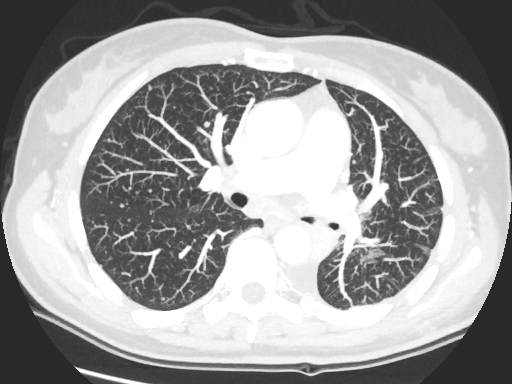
CT of the chest, axial maximum intensity projection, 8 mm slab, lung window.
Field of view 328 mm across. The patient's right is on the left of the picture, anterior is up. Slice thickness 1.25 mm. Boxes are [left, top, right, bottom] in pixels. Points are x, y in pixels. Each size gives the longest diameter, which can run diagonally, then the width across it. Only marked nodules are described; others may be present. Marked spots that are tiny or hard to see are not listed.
Findings: This projection shows at least four nodules. (1) Nodule, 3 mm, in the right mid lung, at (122, 206). (2) Nodule, 4 mm, in the right mid lung, anterior, at (150, 87). (3) Nodule, 6 mm, in the right mid zone, anterior, within [204, 121, 211, 128]. (4) Nodule, 3 mm, in the left mid zone, at (354, 162).
Conclusion: Multiple pulmonary nodules in both lungs, up to 6 mm here.